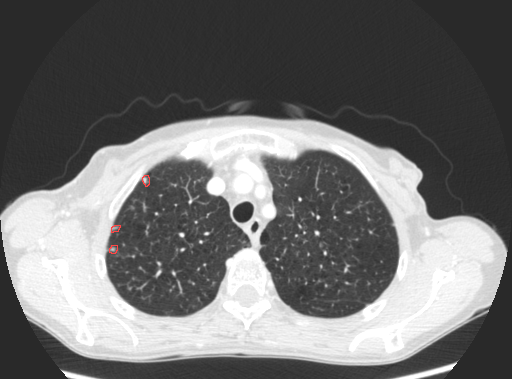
Chest CT, axial image through the upper lungs, lung window.
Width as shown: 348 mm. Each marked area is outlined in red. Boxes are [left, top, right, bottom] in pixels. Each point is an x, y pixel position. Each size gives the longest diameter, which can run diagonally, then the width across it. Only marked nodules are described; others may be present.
- Findings: This slice shows three pulmonary nodules. (1) 5 mm pulmonary nodule in the upper zone of the right lung, subpleural, within [110, 246, 116, 252]. (2) 6 by 3 mm pulmonary nodule in the right upper zone, abutting the pleura, within [112, 226, 119, 231]. (3) Pulmonary nodule, 6 by 4 mm, in the right upper zone, anterior, against the costal pleura, at (146, 180).
- Impression: Three pulmonary nodules in the right lung, the largest 6 mm on this slice.